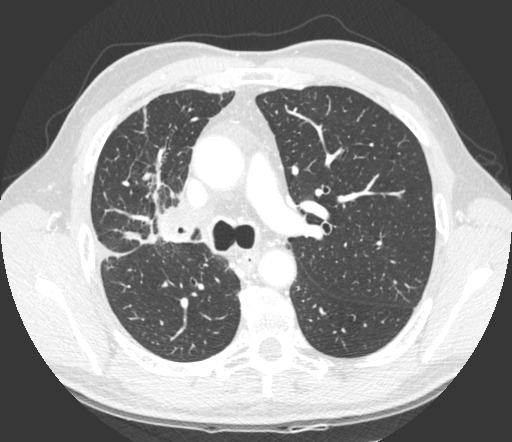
CT of the chest with intravenous contrast, transverse slice, lung window (level -600, width 1500 HU).
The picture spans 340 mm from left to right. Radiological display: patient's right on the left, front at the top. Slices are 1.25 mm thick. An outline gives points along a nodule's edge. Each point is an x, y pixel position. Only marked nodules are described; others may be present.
On this image: A solid mass is seen in the upper zone of the right lung; it measures about 40 by 30 mm on this slice. Its edge follows (158, 217) (159, 231) (165, 239) (186, 241) (196, 228) (200, 228) (203, 237) (207, 237) (213, 208) (210, 204) (195, 208) (182, 200) (176, 208) (169, 207).